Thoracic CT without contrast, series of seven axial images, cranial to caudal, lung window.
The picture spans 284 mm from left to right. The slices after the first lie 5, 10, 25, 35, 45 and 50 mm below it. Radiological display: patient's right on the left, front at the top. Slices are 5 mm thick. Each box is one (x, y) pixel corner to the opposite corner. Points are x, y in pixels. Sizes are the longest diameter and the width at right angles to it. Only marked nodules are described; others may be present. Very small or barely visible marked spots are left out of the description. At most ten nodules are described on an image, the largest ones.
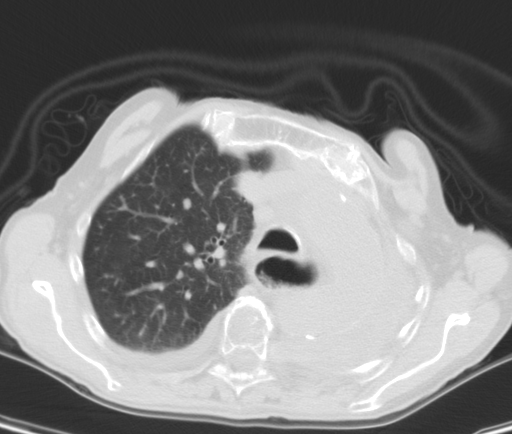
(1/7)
Nodule in the lung, away from the chest wall, about 0.6 x 0.4 cm. Its bounding box is (184, 199) to (190, 209).
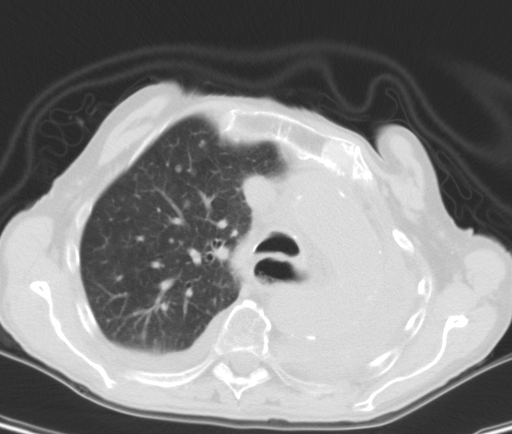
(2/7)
There are three pulmonary nodules on this slice. (1) Nodule, 0.4 x 0.4 cm, anteriorly, away from the chest wall, within (176, 166) to (182, 172). (2) 0.5 x 0.3 cm nodule, at (187, 204). (3) 0.5 x 0.4 cm nodule, anteriorly, peripheral, within (198, 139) to (205, 148).
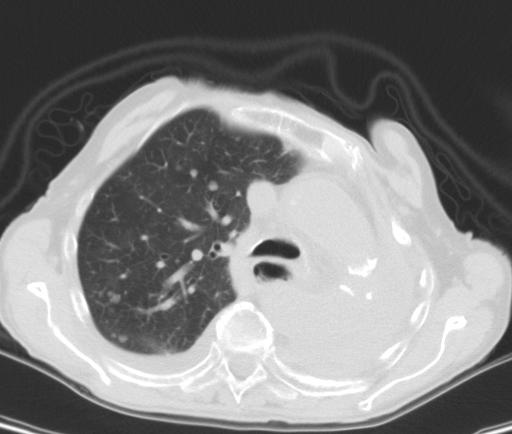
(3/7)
This slice shows at least five nodules. (1) 1.0 x 0.7 cm nodule in the right lung, posteriorly, within (106, 290) to (120, 304). (2) Cluster of touching nodules or irregular nodule, 0.9 x 0.6 cm, in the right lung, posteriorly, subpleural, within (112, 333) to (126, 343). (3) 0.4 x 0.3 cm nodule, anterior, surrounded by aerated lung, within (176, 165) to (182, 171). (4) Nodule, 0.5 x 0.4 cm, anteriorly, surrounded by aerated lung, within (190, 170) to (197, 177). (5) 0.7 x 0.5 cm nodule, surrounded by aerated lung, within (208, 180) to (217, 191).
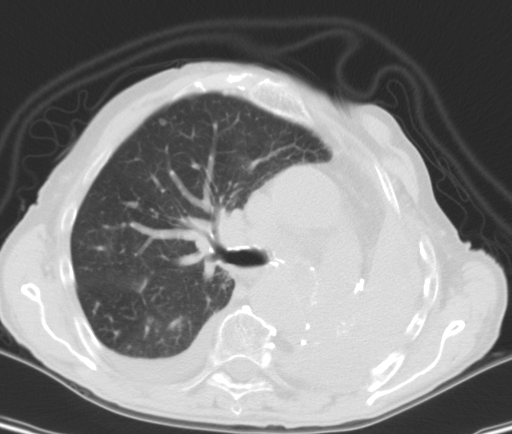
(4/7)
Four nodules are seen on this slice. (1) Nodule, 0.4 x 0.2 cm, in the right lung, posterior, at (128, 347). (2) 0.8 x 0.4 cm nodule in the right lung, away from the chest wall, within (123, 201) to (137, 208). (3) 0.4 x 0.4 cm lesion in the right lung, posteriorly, within (148, 316) to (154, 322). (4) Nodule, 0.5 x 0.4 cm, in the right lung, anterior, subpleural, within (159, 118) to (166, 126).
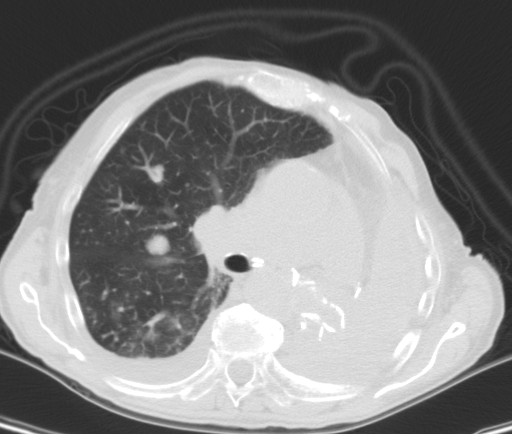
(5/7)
There are three pulmonary nodules on this slice. (1) 0.8 x 0.7 cm lesion in the right lung, posterior, within (144, 328) to (157, 341). (2) 1.3 x 1.1 cm nodule in the right lung, away from the chest wall, within (146, 163) to (166, 185). (3) 1.4 x 1.2 cm solid nodule in the right lung, surrounded by aerated lung, within (145, 235) to (169, 255).
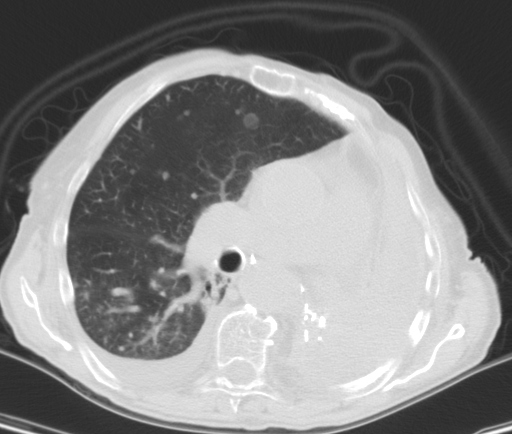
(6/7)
Numerous pulmonary nodules are seen on this slice. (1) 0.4 x 0.4 cm nodule in the right lung, posteriorly, against the costal pleura, at (75, 284). (2) Lesion, 0.6 x 0.4 cm, in the right lung, posterior, within (147, 328) to (156, 335). (3) 0.7 x 0.6 cm nodule in the right lung, posteriorly, surrounded by aerated lung, within (147, 278) to (159, 289). (4) 0.5 x 0.4 cm lesion in the right lung, posteriorly, within (149, 316) to (156, 323). (5) 0.5 x 0.4 cm nodule in the right lung, within (163, 172) to (170, 179). (6) Nodule, 0.5 x 0.4 cm, posteriorly, within (178, 305) to (184, 313). (7) 0.5 x 0.4 cm nodule, anterior, surrounded by aerated lung, within (183, 109) to (190, 116). (8) 0.4 x 0.3 cm nodule, within (192, 192) to (198, 198). (9) 0.5 x 0.3 cm nodule, anteriorly, close to the pleura, within (234, 110) to (242, 115). (10) Nodule, 1.0 x 0.9 cm, anterior, within (245, 111) to (259, 128).
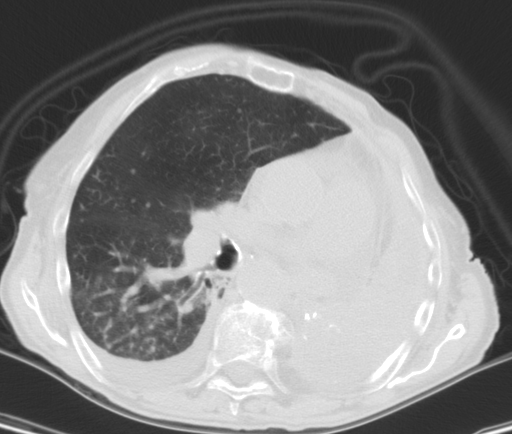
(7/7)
At least 12 nodules are seen on this slice. (1) 0.4 x 0.3 cm nodule in the right lung, posterior, abutting the pleura, within (106, 343) to (112, 349). (2) 0.3 x 0.3 cm nodule in the right lung, posterior, close to the pleura, at (129, 345). (3) 0.4 x 0.3 cm nodule in the right lung, surrounded by aerated lung, at (133, 170). (4) 0.3 x 0.3 cm nodule in the right lung, surrounded by aerated lung, at (133, 201). (5) Nodule, 0.4 x 0.3 cm, in the right lung, anteriorly, surrounded by aerated lung, at (143, 153). (6) Nodule, 0.3 x 0.3 cm, in the right lung, surrounded by aerated lung, at (147, 205). (7) Lesion, 0.4 x 0.3 cm, in the right lung, posteriorly, at (151, 326). (8) 0.4 x 0.3 cm nodule in the right lung, posterior, peripheral, within (148, 346) to (154, 352). (9) Nodule, 0.4 x 0.3 cm, in the right lung, posteriorly, surrounded by aerated lung, within (165, 296) to (172, 300). (10) 0.6 x 0.5 cm nodule, posterior, within (183, 304) to (192, 313).
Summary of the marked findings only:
These slices show multiple nodules.